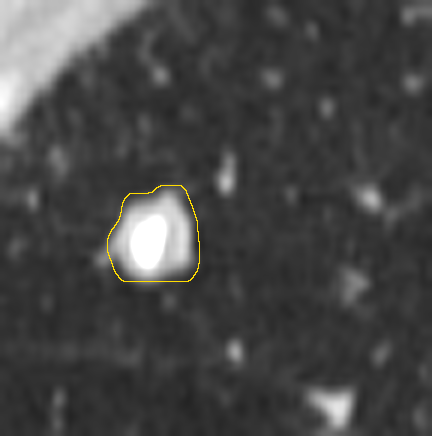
Thoracic CT, magnified coronal reformatted image, lung window (level -450, width 1500 HU).
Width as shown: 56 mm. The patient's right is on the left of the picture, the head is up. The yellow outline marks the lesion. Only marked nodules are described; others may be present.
On this image: There is a nodule in the lung, measuring about 14 x 12 mm.
Conclusion: Nodule in the lung, 14 mm.